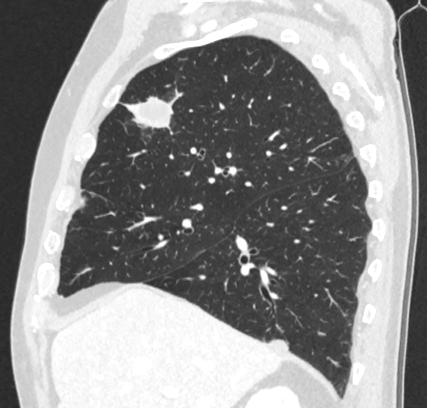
Thoracic CT, contrast-enhanced, sagittal reformat, lung window settings.
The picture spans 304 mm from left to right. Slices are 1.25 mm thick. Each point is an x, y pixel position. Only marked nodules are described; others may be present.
Description: Solid mass in the upper lung, anterior, about 3.2 x 2.1 cm. It is dense throughout, with no ground-glass part. Position: (155, 113).